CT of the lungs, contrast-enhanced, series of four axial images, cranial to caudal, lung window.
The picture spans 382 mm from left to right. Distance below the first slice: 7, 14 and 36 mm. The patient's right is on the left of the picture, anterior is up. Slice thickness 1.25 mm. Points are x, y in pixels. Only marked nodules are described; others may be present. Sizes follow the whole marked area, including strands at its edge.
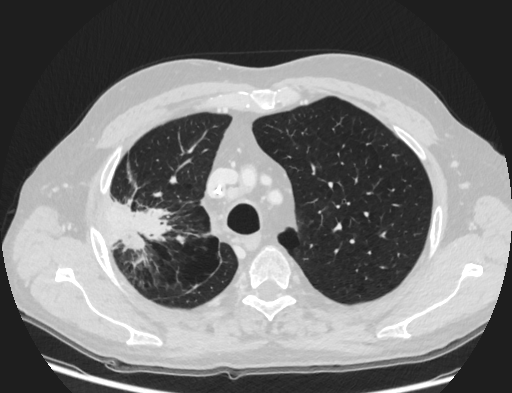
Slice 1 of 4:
This slice shows a solid mass of about 5.3 x 4.8 cm in the upper zone of the right lung, abutting the pleura. It is of uniform soft-tissue density and hides the vessels within it. Location on the image: (121, 224).
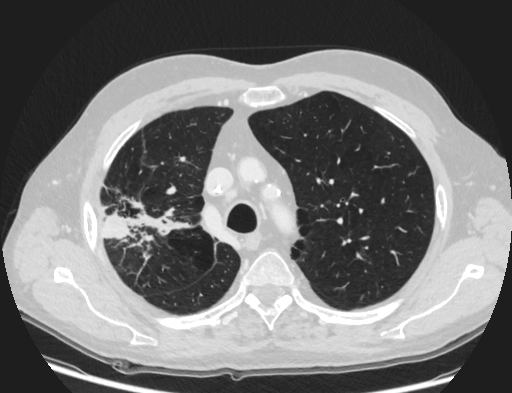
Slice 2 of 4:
A solid mass is seen in the upper zone of the right lung; it measures about 6.8 x 3.4 cm on this slice. Location on the image: (115, 227).
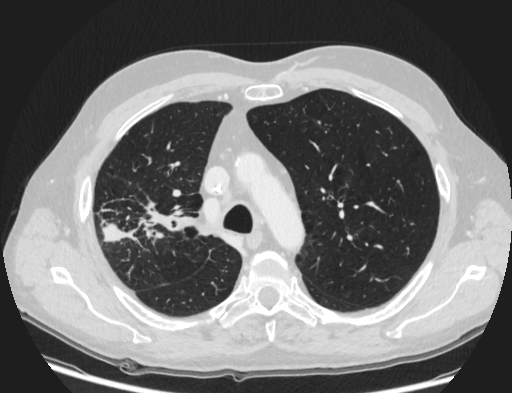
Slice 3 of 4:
Two nodules are seen on this slice. (1) Solid nodule, 2.6 x 1.7 cm, in the upper zone of the right lung, at (112, 234). (2) 2.7 x 1.2 cm solid nodule in the right upper zone, at (173, 223).
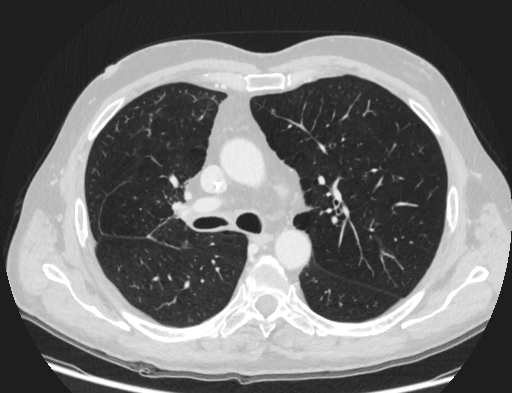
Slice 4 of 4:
No marked nodule on this slice.
Summary: Multiple pulmonary lesions in the right lung.